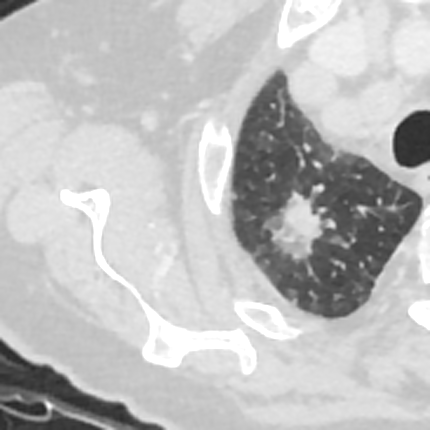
Thoracic CT, axial image, magnified, lung window settings.
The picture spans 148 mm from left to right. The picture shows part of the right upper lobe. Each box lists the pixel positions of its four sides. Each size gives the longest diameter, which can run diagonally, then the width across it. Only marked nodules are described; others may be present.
Findings: There is a solid pulmonary nodule in the right upper lobe, subpleural, measuring about 2.6 x 2.1 cm. It lies within left=263, top=190, right=325, bottom=265.
Summary: Solid pulmonary nodule in the right upper lobe, 2.6 cm.